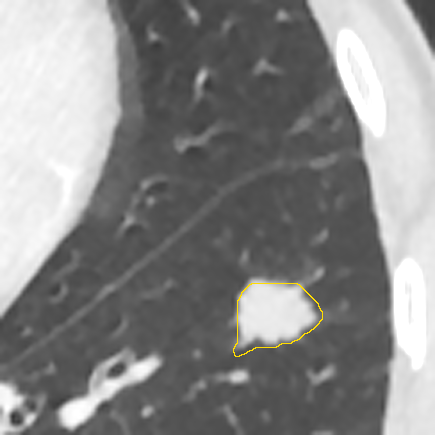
Thoracic CT, magnified axial image, lung window.
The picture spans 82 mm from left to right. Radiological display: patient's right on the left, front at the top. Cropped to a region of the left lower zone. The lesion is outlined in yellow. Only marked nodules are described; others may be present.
{"findings": "There is a solid pulmonary nodule in the lower zone of the left lung, measuring about 1.8 x 1.3 cm.", "appearance": "It is dense throughout, with no ground-glass part."}